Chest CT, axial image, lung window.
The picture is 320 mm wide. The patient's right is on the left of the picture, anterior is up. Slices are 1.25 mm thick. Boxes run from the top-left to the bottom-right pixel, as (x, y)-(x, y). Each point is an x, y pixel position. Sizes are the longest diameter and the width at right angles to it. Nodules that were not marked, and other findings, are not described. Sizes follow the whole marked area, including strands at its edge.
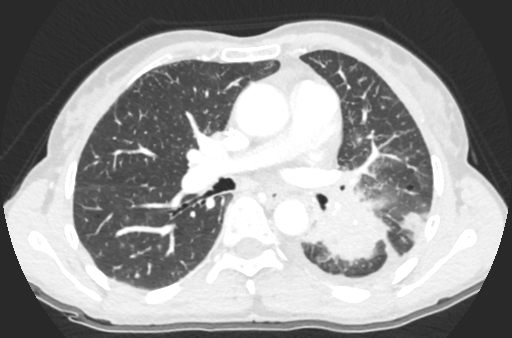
FINDINGS: This slice shows at least two lesions. (1) 0.3 x 0.3 cm nodule in the right mid lung, posteriorly, surrounded by aerated lung, at (159, 246). (2) Irregular mass or group of merging nodules, 6.4 x 5.1 cm, in the left lung, posteriorly, within (302, 185)-(402, 272).
Impression: Multiple pulmonary lesions in both lungs, up to 6.4 cm here.